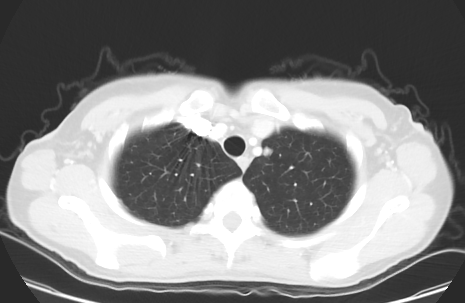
CT of the lungs, contrast-enhanced, series of seven axial images, cranial to caudal, lung window settings.
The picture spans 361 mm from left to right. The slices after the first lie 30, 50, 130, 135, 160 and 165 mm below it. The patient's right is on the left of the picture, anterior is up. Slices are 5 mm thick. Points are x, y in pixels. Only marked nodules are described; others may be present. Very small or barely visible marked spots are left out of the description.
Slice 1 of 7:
A rounded nodule is seen in the left apical lung, anteriorly, against the mediastinum or hilum; it measures about 8 mm on this slice. It lies at (267, 151).
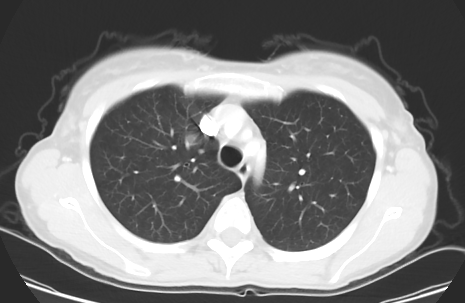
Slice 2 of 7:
This slice shows a solid nodule of about 10 by 8 mm in the upper zone of the right lung. Location on the image: (191, 139).
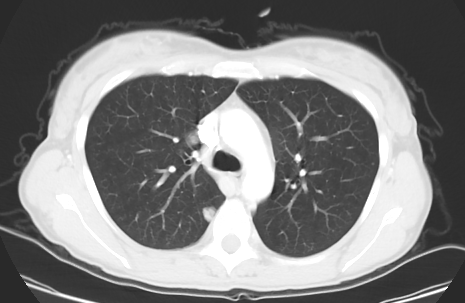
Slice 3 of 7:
This slice shows two pulmonary nodules. (1) 11 by 9 mm solid nodule in the upper zone of the right lung, at (194, 139). (2) 14 by 11 mm nodule in the right lung, posterior, at (209, 212).
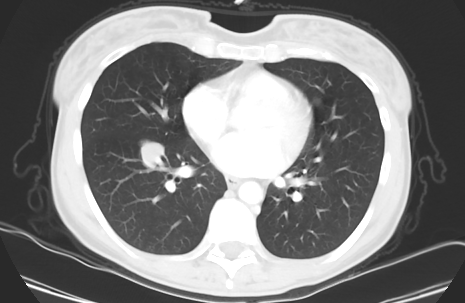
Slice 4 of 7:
There is a solid nodule in the right lung, surrounded by aerated lung, measuring about 21 by 18 mm. Location on the image: (151, 152).
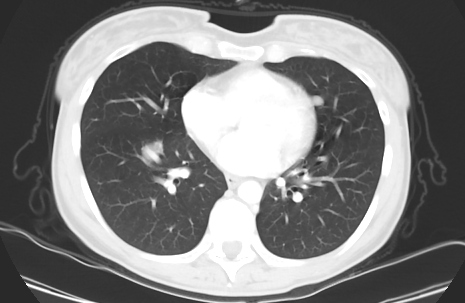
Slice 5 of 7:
Two nodules are seen on this slice. (1) Solid nodule, 20 by 15 mm, in the right lung, at (150, 152). (2) 10 by 8 mm nodule in the left lower zone, anteriorly, at (318, 101).
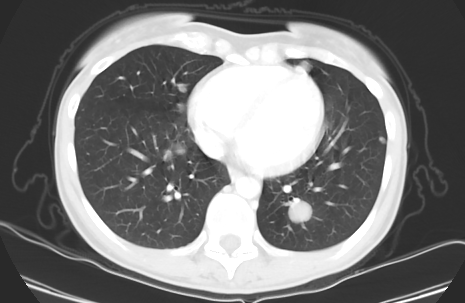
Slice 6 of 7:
This slice shows at least five nodules. (1) Nodule, 8 by 6 mm, in the lower zone of the right lung, at (182, 106). (2) 7 by 5 mm nodule in the right lower lung, anterior, at (183, 89). (3) Solid nodule, 21 by 19 mm, in the left lower zone, posterior, away from the chest wall, at (300, 212). (4) Nodule, 10 by 8 mm, in the lower zone of the left lung, anterior, at (306, 66). (5) Nodule, 7 mm, in the left lower zone, in contact with the chest wall pleura, at (382, 140).
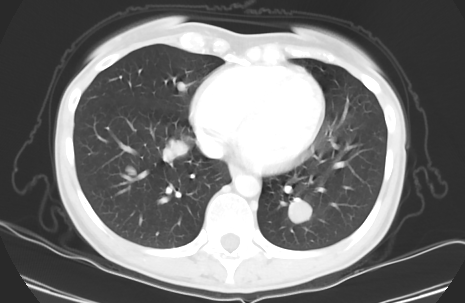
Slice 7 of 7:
There are four pulmonary nodules on this slice. (1) 10 by 7 mm nodule in the lower zone of the right lung, away from the chest wall, at (131, 171). (2) 22 by 17 mm solid nodule in the lower zone of the right lung, at (176, 147). (3) Nodule, 9 by 6 mm, in the lower zone of the right lung, anteriorly, at (181, 85). (4) Solid nodule, 20 by 18 mm, in the left lower zone, posterior, away from the chest wall, at (299, 212).
Conclusion: These slices show multiple nodules in both lungs.